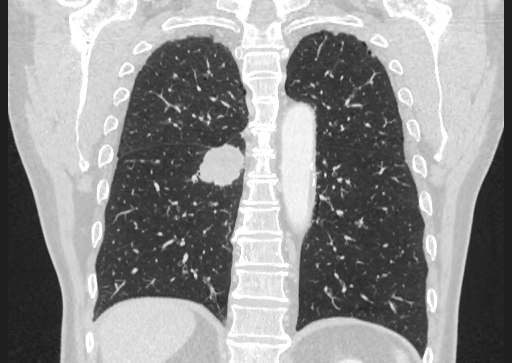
Chest CT with intravenous contrast, coronal reformat, lung window settings.
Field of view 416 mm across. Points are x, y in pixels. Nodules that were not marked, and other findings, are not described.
- Findings: Solid mass in the right mid zone, about 41 x 35 mm.
- Position: (222, 165).
- Impression: 41 mm solid mass in the right mid lung.